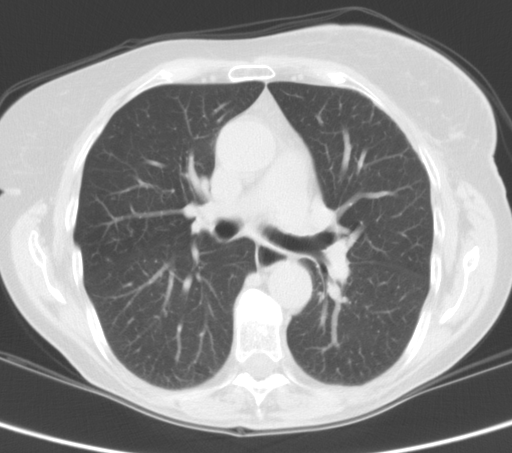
CT of the lungs, five axial slices from top to bottom, lung window settings.
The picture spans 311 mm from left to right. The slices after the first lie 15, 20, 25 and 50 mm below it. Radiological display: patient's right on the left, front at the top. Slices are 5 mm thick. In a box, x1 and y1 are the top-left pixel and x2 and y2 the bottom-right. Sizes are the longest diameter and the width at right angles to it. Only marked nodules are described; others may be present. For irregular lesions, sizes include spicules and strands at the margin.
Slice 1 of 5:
No nodule is recorded at this level.
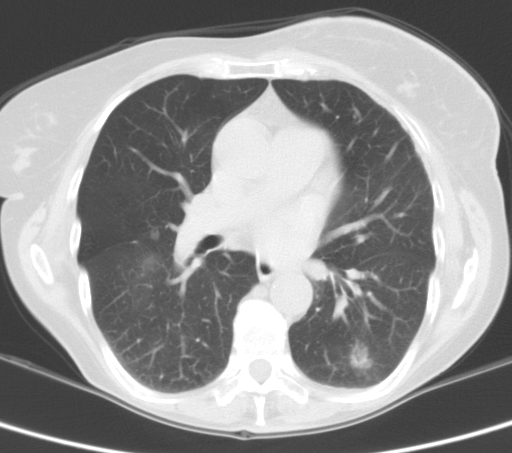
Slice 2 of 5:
A nodule is seen in the left mid zone, posterior, subpleural; it measures about 19 by 14 mm on this slice. Location on the image: x1=350 y1=340 x2=373 y2=370.
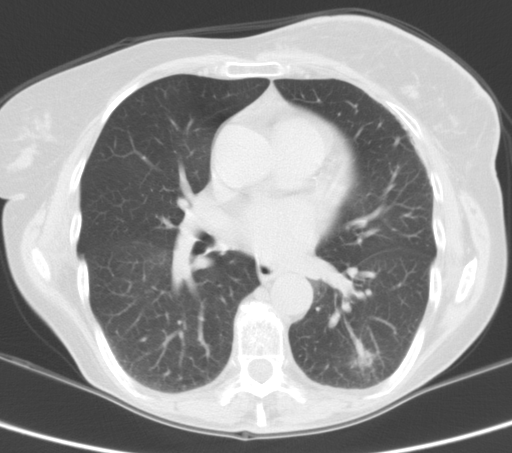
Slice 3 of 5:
It measures about 17 by 12 mm on this slice. Location on the image: x1=350 y1=349 x2=375 y2=371.
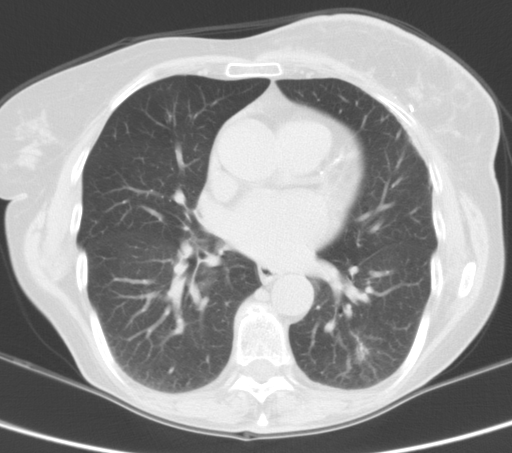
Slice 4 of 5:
It measures about 13 by 9 mm on this slice. Location on the image: x1=354 y1=343 x2=368 y2=363.
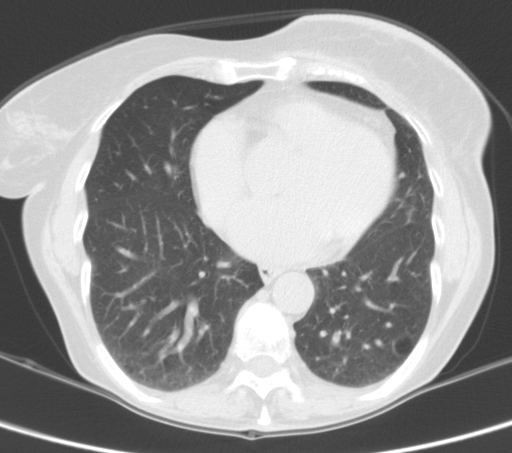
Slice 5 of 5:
No nodule is marked on this slice.
Impression: Nodule in the left mid zone, up to 19 mm on these images.